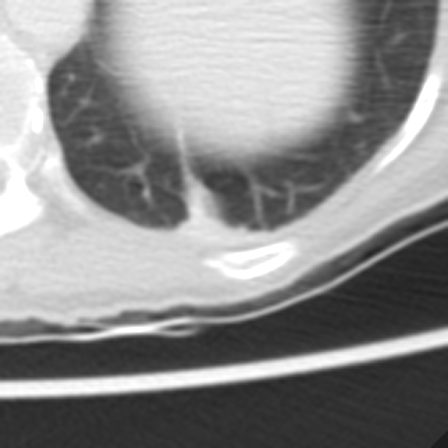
Chest CT, four magnified axial slices from top to bottom, lung window settings.
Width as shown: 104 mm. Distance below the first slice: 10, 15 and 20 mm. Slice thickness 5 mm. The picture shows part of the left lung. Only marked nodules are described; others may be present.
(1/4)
This slice shows a solid lesion of about 18 x 7 mm in the left lung.
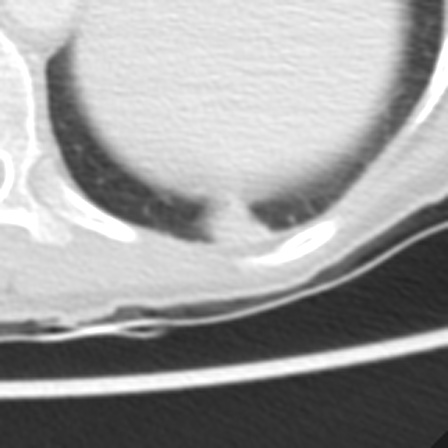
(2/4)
There is a solid lesion in the left lung, measuring about 17 x 11 mm. It is of uniform soft-tissue density and hides the vessels within it.
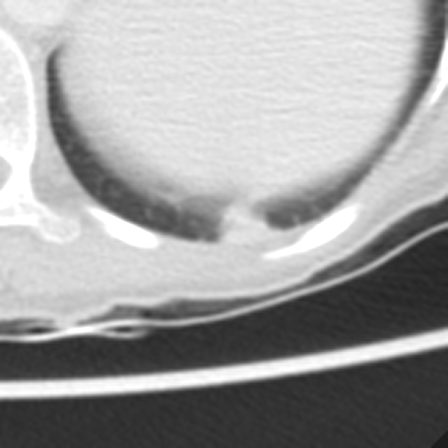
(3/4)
There is a solid lesion in the left lung, measuring about 14 x 9 mm.
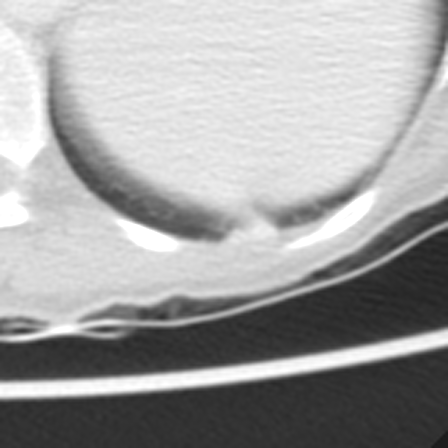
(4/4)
Solid lesion in the left lung, about 13 x 6 mm.
Conclusion: Solid lesion in the left lung, up to 18 mm on these images.